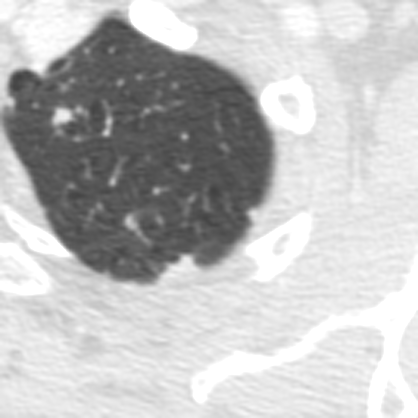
CT of the lungs, magnified axial slice, lung window (level -600, width 1600 HU).
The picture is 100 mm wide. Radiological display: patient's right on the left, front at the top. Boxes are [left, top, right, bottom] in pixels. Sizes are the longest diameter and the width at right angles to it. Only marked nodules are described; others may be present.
FINDINGS: This slice shows two pulmonary nodules. (1) Nodule, 0.6 x 0.4 cm, within [53, 109, 73, 126]. (2) 1.0 x 0.6 cm solid nodule, within [160, 256, 199, 282].
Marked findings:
Two pulmonary nodules, the largest 1.0 cm on this slice.